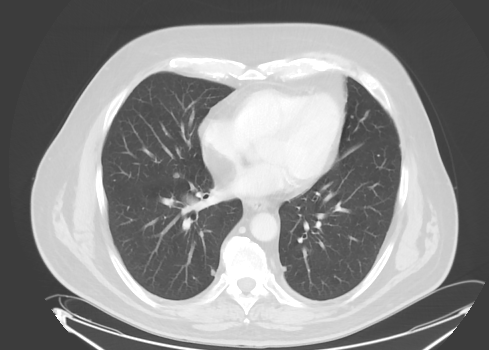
CT of the lungs, axial slice, lung window.
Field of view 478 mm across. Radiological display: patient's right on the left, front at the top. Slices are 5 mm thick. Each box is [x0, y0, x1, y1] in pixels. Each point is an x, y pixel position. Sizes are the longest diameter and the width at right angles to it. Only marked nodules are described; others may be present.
Description: This slice shows six pulmonary nodules. (1) Nodule, 5 mm, in the right lower lung, peripheral, at (114, 180). (2) 8 mm nodule in the right lower lung, away from the chest wall, within [173, 172, 180, 179]. (3) 8 by 5 mm nodule in the right lower zone, posteriorly, at (212, 273). (4) 5 by 3 mm nodule in the left lower lung, posteriorly, at (285, 269). (5) 3 mm nodule in the lower zone of the left lung, anterior, at (351, 116). (6) Nodule, 5 by 3 mm, in the lower zone of the left lung, away from the chest wall, at (379, 155).
Conclusion: Multiple pulmonary nodules in both lungs, up to 8 mm here.